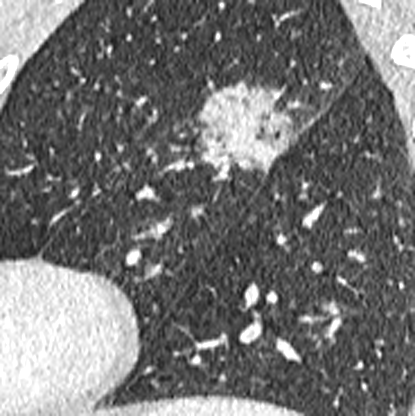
Chest CT, sagittal reformatted image, magnified, lung window (level -500, width 1500 HU).
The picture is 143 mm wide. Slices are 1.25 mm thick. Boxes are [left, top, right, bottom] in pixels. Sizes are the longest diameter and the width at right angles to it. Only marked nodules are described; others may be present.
A solid mass is seen in the lung; it measures about 36 by 33 mm on this plane. It lies within [199, 81, 299, 171].